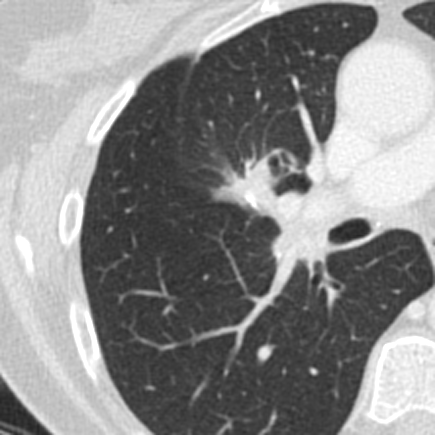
CT of the lungs, axial image, magnified, lung window (level -500, width 1500 HU).
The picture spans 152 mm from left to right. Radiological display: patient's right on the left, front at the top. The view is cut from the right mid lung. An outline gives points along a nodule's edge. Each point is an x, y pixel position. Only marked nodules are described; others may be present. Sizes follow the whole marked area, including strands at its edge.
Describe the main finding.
There is a solid lung mass in the mid zone of the right lung, against the mediastinum or hilum, measuring about 38 by 23 mm.
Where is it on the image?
Its edge follows 227,167 225,185 212,195 243,205 249,191 259,210 278,224 272,243 276,254 290,246 298,249 299,221 281,214 267,157 244,176.